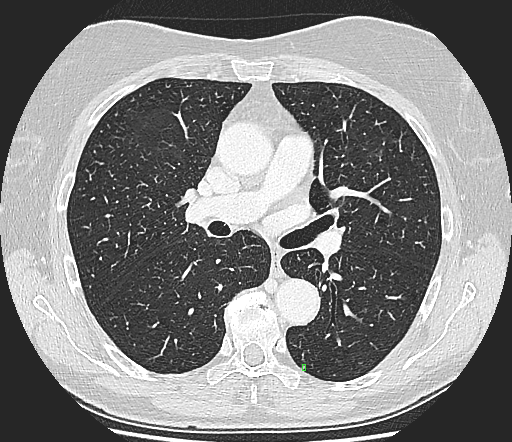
Thoracic CT with intravenous contrast, axial image, lung window.
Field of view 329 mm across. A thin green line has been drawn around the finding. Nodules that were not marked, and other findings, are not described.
On this image: A pulmonary nodule is seen in the mid zone of the left lung, posterior, abutting the mediastinal or hilar structures; it measures about 0.3 x 0.2 cm on this slice.
Impression: Left mid zone: pulmonary nodule, 0.3 cm.